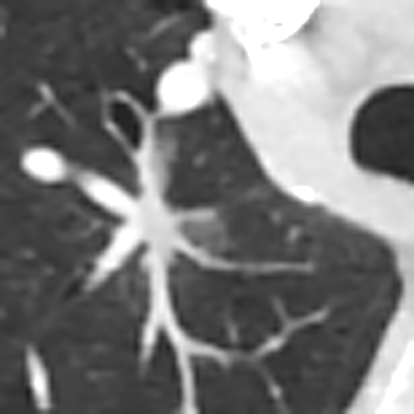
Chest CT, targeted axial image, lung window (level -500, width 1500 HU).
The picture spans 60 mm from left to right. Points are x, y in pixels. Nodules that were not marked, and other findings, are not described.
{"findings": "There is a solid lesion in the lung, measuring about 0.8 x 0.5 cm.", "position": "It lies at (163, 228)."}